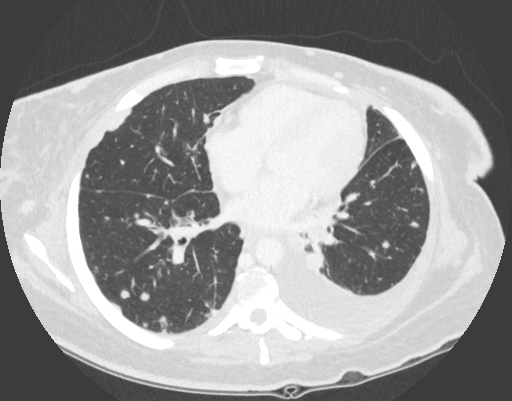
Chest CT with intravenous contrast, axial slice, lung window.
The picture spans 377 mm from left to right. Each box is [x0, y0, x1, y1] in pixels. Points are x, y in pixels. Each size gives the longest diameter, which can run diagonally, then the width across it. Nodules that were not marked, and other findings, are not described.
{"findings": "Ten nodules are seen on this slice. (1) 4 mm nodule in the right lower zone, at (88, 176). (2) 10 by 5 mm nodule in the right lung, posteriorly, within [94, 262, 100, 275]. (3) 9 mm nodule in the lower zone of the right lung, posterior, close to the pleura, within [119, 289, 129, 299]. (4) 7 mm nodule in the right lower lung, posteriorly, away from the chest wall, within [141, 293, 149, 301]. (5) 6 by 4 mm nodule in the right lung, posterior, in contact with the chest wall pleura, within [142, 322, 148, 327]. (6) Nodule, 10 by 8 mm, in the right lung, posterior, abutting the pleura, within [157, 318, 167, 331]. (7) 10 by 6 mm nodule in the lower zone of the right lung, anterior, within [204, 113, 211, 125]. (8) 4 mm nodule in the lower zone of the left lung, posteriorly, subpleural, at (379, 278). (9) Nodule, 5 mm, in the left lower lung, posteriorly, within [383, 243, 389, 249]. (10) 6 mm nodule in the left lower zone, subpleural, within [412, 221, 420, 227].", "impression": "Multiple pulmonary nodules in both lungs, up to 10 mm here."}